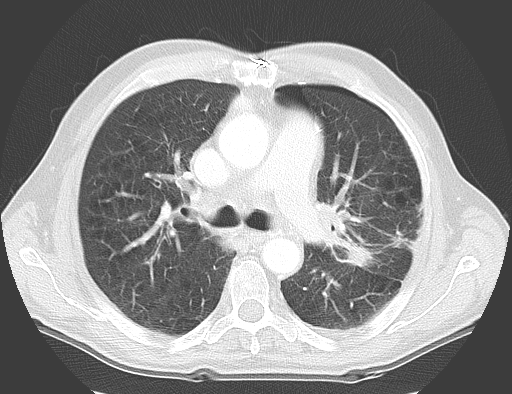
CT of the chest, axial image, lung window (level -600, width 1600 HU).
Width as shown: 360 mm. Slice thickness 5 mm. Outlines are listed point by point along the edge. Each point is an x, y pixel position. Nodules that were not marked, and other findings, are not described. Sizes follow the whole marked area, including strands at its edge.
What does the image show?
There is a solid mass in the left lung, measuring about 26 x 14 mm.
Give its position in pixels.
Its edge follows 339,243 340,246 348,250 348,261 350,263 361,266 363,263 373,257 372,254 362,247 353,247 351,244 342,240.